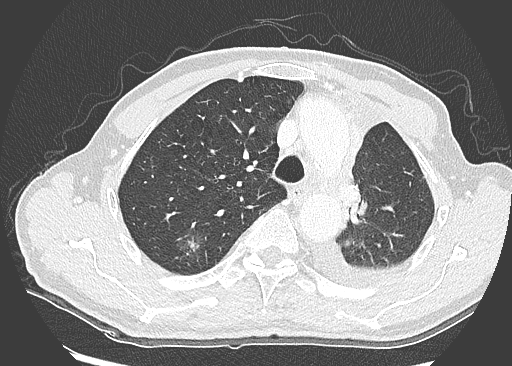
Chest CT with intravenous contrast, axial slice, lung window (level -600, width 1600 HU).
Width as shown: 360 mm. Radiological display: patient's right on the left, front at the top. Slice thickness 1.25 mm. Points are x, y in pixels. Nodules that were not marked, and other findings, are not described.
FINDINGS: There is a subsolid nodule in the upper zone of the right lung, posteriorly, measuring about 0.9 x 0.6 cm. Location on the image: (191, 246).